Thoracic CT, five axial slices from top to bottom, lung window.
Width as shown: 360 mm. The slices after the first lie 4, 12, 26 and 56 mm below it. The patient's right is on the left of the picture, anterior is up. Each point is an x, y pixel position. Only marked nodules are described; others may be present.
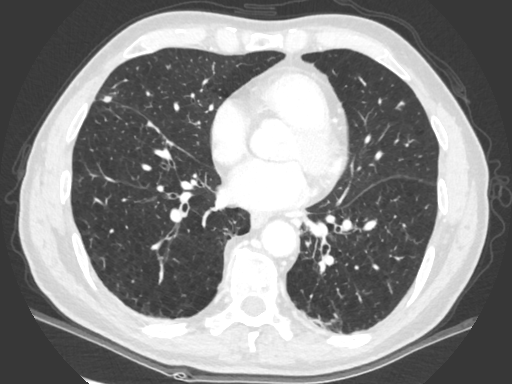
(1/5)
There is a nodule in the right lung, anteriorly, close to the pleura, measuring about 0.5 x 0.4 cm. It lies about 6 mm from the chest wall pleura. Position: (107, 99).
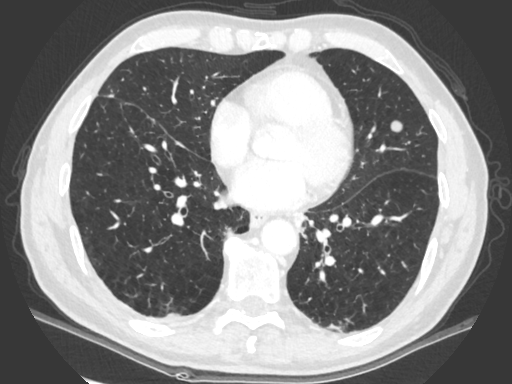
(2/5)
A solid nodule is seen in the lower zone of the left lung, anterior; it measures about 0.7 x 0.6 cm on this slice. It lies at (397, 127).
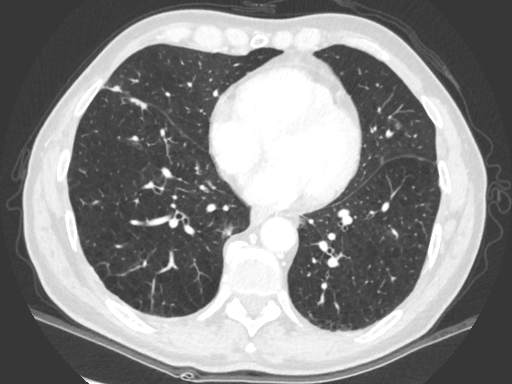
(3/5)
There is a nodule in the right lower lung, anterior, measuring about 0.3 x 0.3 cm. Position: (116, 89).
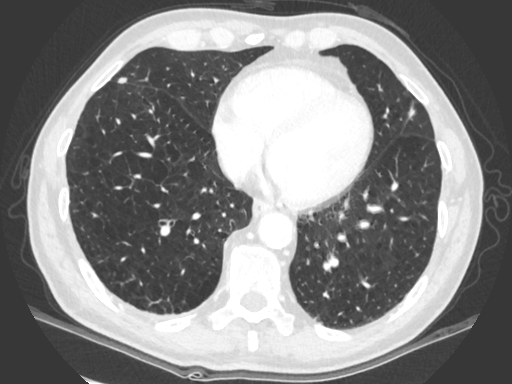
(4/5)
A nodule is seen in the right lower lung, anteriorly, subpleural; it measures about 0.5 x 0.4 cm on this slice. It lies at (121, 81).
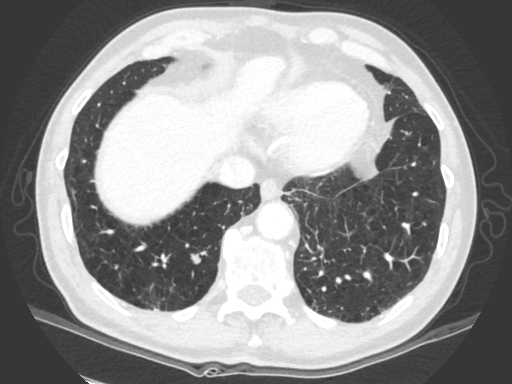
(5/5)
A solid nodule is seen in the right lower lobe, posterior; it measures about 0.6 x 0.4 cm on this slice. Location on the image: (195, 258).
IMPRESSION: Multiple pulmonary nodules in both lungs.